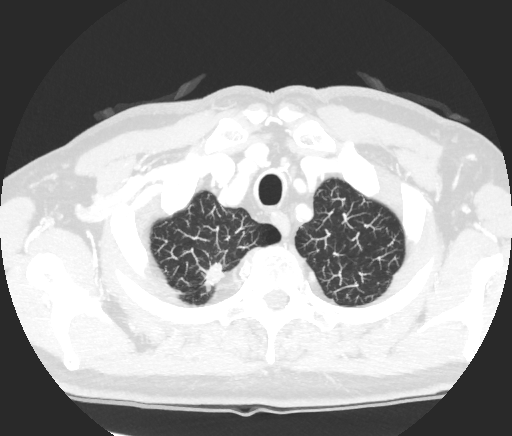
CT of the lungs with intravenous contrast, axial maximum intensity projection, 8 mm slab, lung window settings.
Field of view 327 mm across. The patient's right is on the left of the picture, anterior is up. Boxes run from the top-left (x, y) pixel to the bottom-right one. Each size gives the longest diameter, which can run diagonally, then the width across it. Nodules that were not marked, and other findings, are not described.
On this image: A solid nodule is seen in the right apical lung, posteriorly; it measures about 17 by 12 mm on this projection. Location on the image: (205, 263) to (226, 286).
Impression: Apical zone of the right lung: solid nodule, 17 mm.